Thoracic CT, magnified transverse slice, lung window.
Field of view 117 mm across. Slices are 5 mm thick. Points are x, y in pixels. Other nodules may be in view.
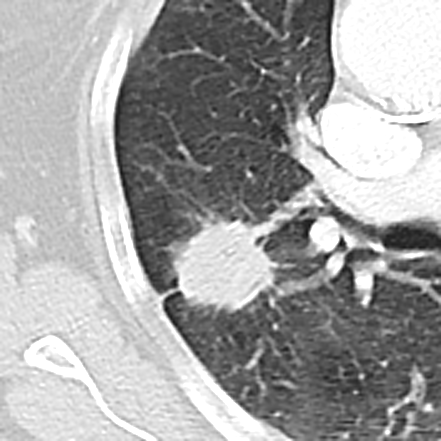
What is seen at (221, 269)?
Solid mass in the lung, subpleural, about 25 by 23 mm.